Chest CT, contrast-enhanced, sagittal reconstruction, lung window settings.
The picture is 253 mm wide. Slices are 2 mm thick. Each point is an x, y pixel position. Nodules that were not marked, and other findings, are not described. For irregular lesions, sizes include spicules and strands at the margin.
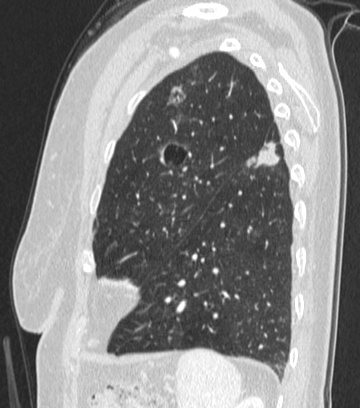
Solid nodule in the lung, posteriorly, about 27 x 16 mm. It is of uniform soft-tissue density and hides the vessels within it. It lies at (268, 157).